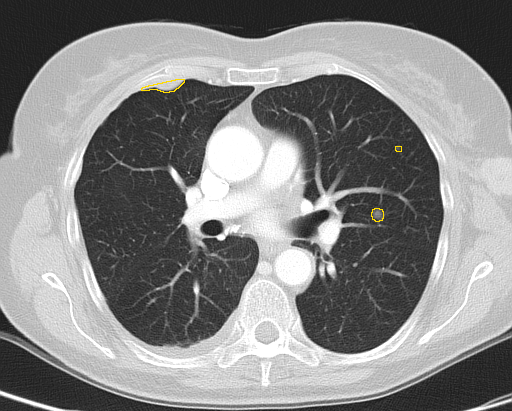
CT of the lungs, contrast-enhanced, axial slice, lung window (level -450, width 1500 HU).
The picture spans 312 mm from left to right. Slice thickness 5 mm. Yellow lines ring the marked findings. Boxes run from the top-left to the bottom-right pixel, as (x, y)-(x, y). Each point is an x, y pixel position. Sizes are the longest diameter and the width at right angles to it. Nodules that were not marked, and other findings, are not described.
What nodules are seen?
Three nodules are seen on this slice. (1) 26 by 6 mm band-like opacity in the right lung, anteriorly, within (142, 80)-(183, 91). (2) 8 mm pulmonary nodule in the mid zone of the left lung, away from the chest wall, within (372, 209)-(382, 220). (3) Pulmonary nodule, 3 mm, in the left mid lung, anterior, at (397, 148).